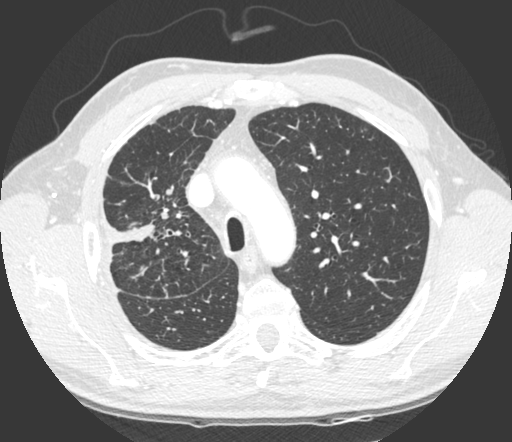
Chest CT, contrast-enhanced, axial image, lung window settings.
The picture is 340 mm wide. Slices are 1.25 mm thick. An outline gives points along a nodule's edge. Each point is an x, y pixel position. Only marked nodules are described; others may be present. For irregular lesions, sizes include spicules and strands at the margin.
FINDINGS: This slice shows a solid mass of about 6.0 x 3.7 cm in the right upper lobe. Outline: 102,205 102,261 115,294 118,290 108,270 111,245 116,241 141,240 149,234 153,226 148,225 138,230 134,228 126,233 117,232 106,222.